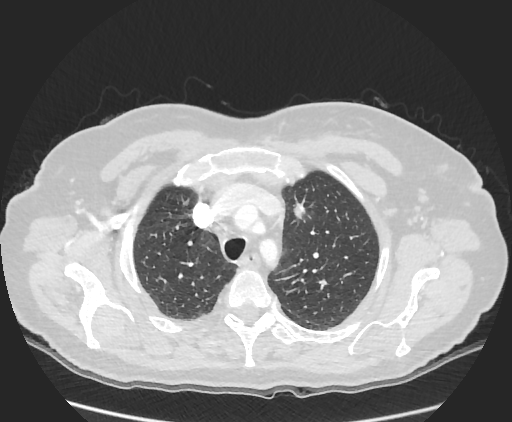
CT of the lungs, contrast-enhanced, axial slice at the level of the upper lung zones, lung window settings.
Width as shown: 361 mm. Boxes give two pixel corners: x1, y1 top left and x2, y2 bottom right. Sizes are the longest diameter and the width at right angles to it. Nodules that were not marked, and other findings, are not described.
Solid nodule in the upper zone of the left lung, about 10 x 8 mm. It is larger on the slices below. Location on the image: x1=293 y1=205 x2=304 y2=219.